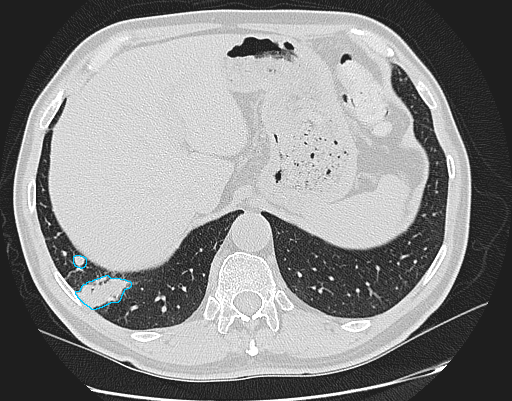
Chest CT without contrast, axial image, lung window settings.
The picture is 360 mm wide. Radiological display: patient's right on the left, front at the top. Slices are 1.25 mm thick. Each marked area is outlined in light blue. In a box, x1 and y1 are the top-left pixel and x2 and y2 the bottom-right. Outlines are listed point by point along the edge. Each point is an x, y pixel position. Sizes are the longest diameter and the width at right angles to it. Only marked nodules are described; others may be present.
Findings: Two lesions are seen on this slice. (1) Solid lung nodule, 9 mm, in the right lower lobe, within x1=74 y1=256 x2=85 y2=267. (2) Solid mass, 39 by 21 mm, in the right lower lobe, posteriorly, outline 130,283 124,280 110,279 106,276 87,283 82,287 79,292 76,293 85,303 92,308 95,308 110,301 117,301 123,289 128,287.
Impression: Multiple pulmonary lesions in the right lung, up to 39 mm here.